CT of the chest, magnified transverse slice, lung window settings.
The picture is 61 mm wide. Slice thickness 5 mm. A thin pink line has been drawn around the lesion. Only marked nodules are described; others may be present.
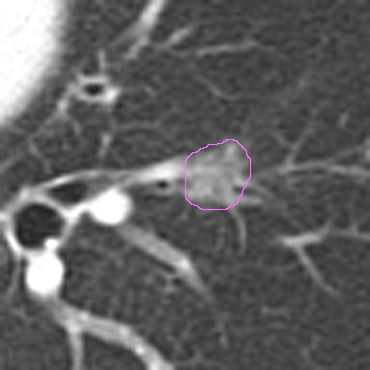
FINDINGS: There is a nodule in the lung, away from the chest wall, measuring about 1.2 x 1.0 cm.